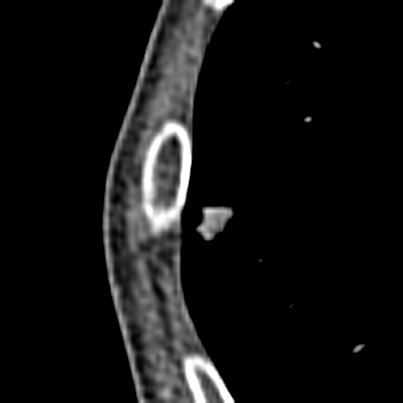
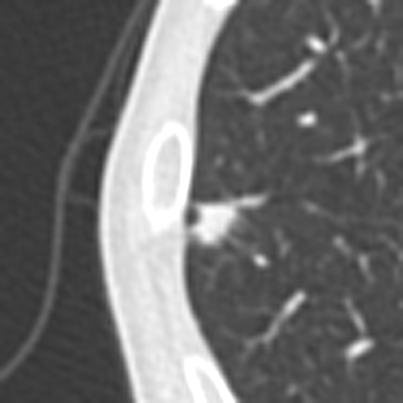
Chest CT, magnified axial image, mediastinal window, then lung window.
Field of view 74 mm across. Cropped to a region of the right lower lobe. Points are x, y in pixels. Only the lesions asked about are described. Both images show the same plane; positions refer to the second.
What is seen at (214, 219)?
Cluster of touching nodules or irregular nodule in the right lower lobe, against the costal pleura, about 15 by 9 mm. It is dense throughout, with no ground-glass part.